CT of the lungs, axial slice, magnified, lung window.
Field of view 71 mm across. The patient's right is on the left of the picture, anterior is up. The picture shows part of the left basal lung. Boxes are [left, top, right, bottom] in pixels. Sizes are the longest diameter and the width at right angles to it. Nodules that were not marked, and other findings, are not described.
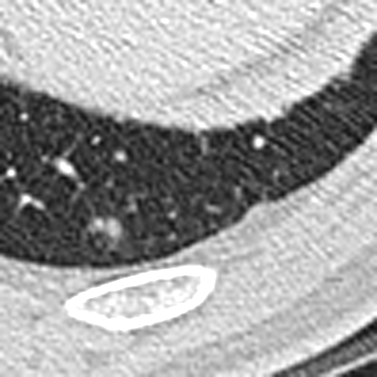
This slice shows a solid lung nodule of about 0.4 x 0.4 cm in the basal zone of the left lung. It is larger on the slices below. Location on the image: [107, 221, 125, 239].